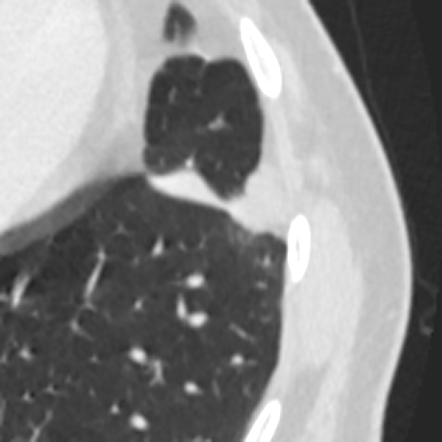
CT of the lungs, series of seven magnified axial images, cranial to caudal, lung window.
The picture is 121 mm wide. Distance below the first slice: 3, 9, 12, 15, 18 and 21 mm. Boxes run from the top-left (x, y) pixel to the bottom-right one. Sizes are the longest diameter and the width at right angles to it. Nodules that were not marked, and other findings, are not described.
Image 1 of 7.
A solid mass is seen in the lung; it measures about 16 by 12 mm on this slice. This slice passes near its upper edge. Position: (245, 175) to (289, 230).
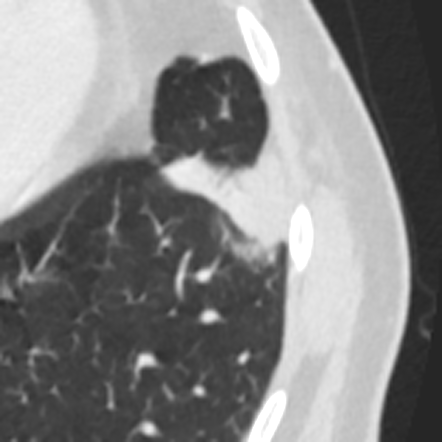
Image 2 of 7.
Solid mass in the lung, about 26 by 16 mm. It is larger on the slices below. Location on the image: (234, 152) to (292, 247).
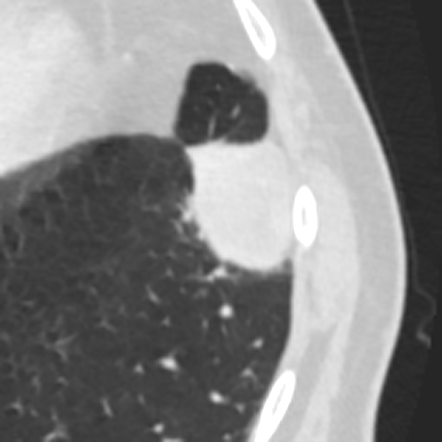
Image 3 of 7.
Solid mass in the lung, about 35 by 29 mm. It is dense throughout, with no ground-glass part. It lies within (197, 144) to (295, 269).
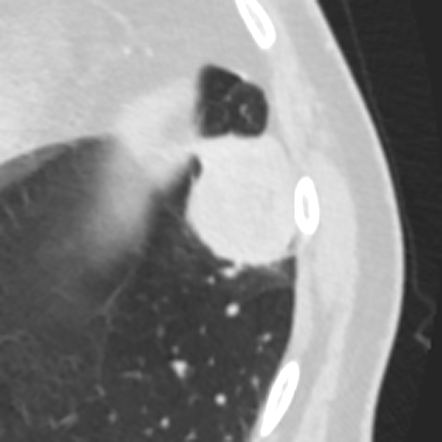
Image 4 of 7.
Solid mass in the lung, about 36 by 30 mm. It lies within (191, 135) to (295, 264).
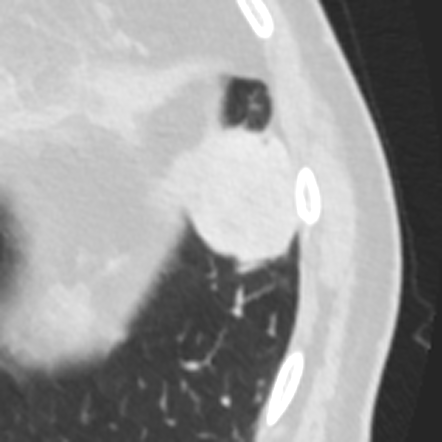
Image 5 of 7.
This slice shows a solid mass of about 36 by 30 mm in the lung. Position: (189, 132) to (297, 263).
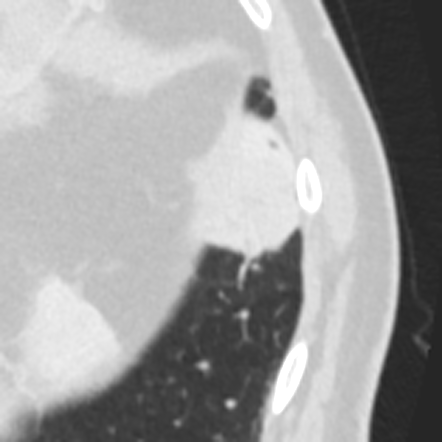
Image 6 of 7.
This slice shows an ovoid solid mass of about 38 by 28 mm in the lung. Position: (197, 118) to (297, 255).
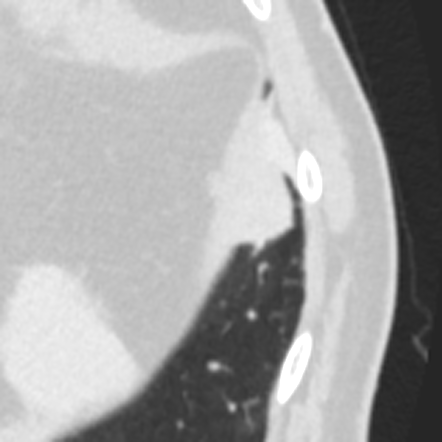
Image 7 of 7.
A solid mass is seen in the lung; it measures about 39 by 19 mm on this slice. Location on the image: (222, 107) to (289, 244).
Summary: Solid mass in the lung. It measures 36 by 30 mm on its widest slice and 25 mm from top to bottom, volume about 13 mL.